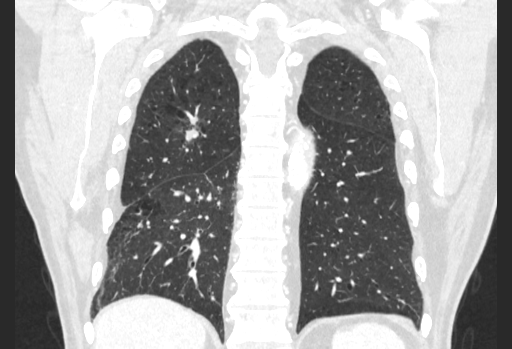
Thoracic CT, contrast-enhanced, coronal reconstruction, lung window (level -550, width 1400 HU).
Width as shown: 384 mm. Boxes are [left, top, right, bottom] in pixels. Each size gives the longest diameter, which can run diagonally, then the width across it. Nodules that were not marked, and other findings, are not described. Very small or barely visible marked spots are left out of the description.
This plane shows a solid lung nodule of about 7 mm in the upper zone of the right lung. It is of uniform soft-tissue density and hides the vessels within it. Location on the image: [189, 116, 198, 123].